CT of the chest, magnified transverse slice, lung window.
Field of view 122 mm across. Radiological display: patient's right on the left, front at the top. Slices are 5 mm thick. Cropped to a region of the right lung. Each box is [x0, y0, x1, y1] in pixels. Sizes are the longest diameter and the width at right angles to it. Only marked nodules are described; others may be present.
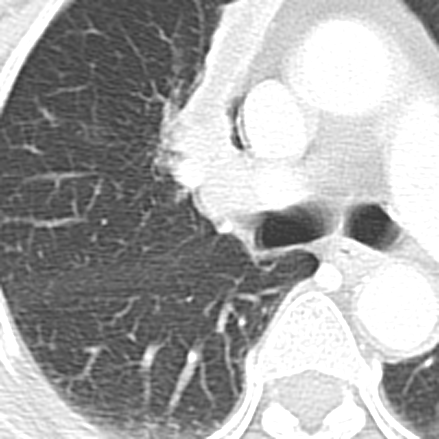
Description: This slice shows a solid mass of about 1.9 x 1.7 cm in the right lung. Position: [199, 157, 259, 217].